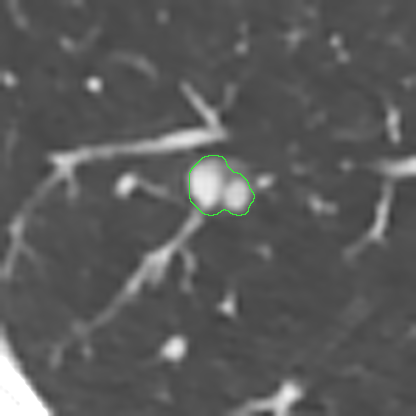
CT of the chest, enlarged axial slice, lung window.
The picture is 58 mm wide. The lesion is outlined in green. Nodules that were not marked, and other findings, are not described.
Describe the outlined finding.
Solid nodule in the lung, about 9 mm.